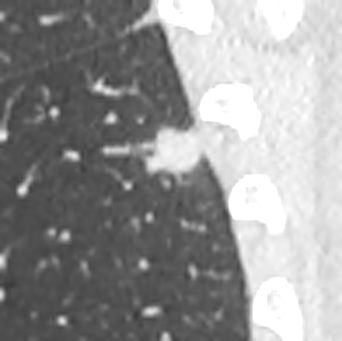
Chest CT, targeted sagittal reconstruction, lung window (level -600, width 1500 HU).
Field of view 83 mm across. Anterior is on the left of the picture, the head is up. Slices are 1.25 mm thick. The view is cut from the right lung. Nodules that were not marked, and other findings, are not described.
This plane shows a solid lung nodule of about 1.6 x 1.3 cm in the right lung. It is dense throughout, with no ground-glass part.